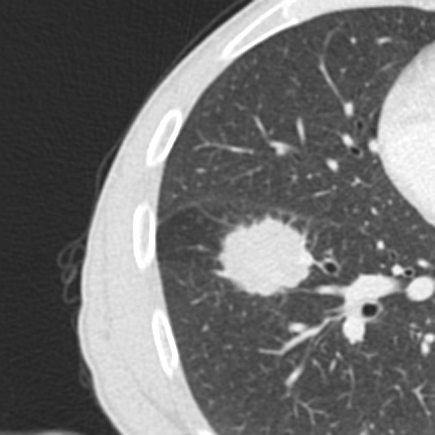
CT of the chest, axial image, magnified, lung window (level -500, width 1500 HU).
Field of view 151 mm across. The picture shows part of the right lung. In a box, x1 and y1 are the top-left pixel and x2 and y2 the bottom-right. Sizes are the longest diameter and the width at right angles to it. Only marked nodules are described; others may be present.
{"findings": "A solid mass is seen in the right lung, surrounded by aerated lung; it measures about 3.4 x 2.9 cm on this slice.", "position": "It lies within x1=217 y1=213 x2=312 y2=296.", "impression": "Solid mass in the right lung, 3.4 cm."}